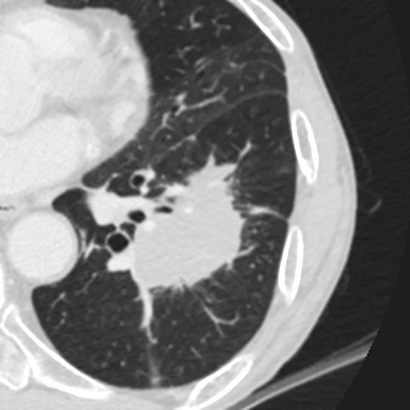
CT of the lungs, targeted axial slice, lung window.
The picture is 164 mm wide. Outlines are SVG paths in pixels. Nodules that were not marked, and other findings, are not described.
On this image: There is a solid mass in the lung, measuring about 63 by 40 mm. It is larger on the slices above. Its edge follows M235 166L216 165L211 154L201 170L184 177L167 212L148 216L152 229L136 226L127 250L129 272L142 292L188 290L233 262L246 223L227 182Z.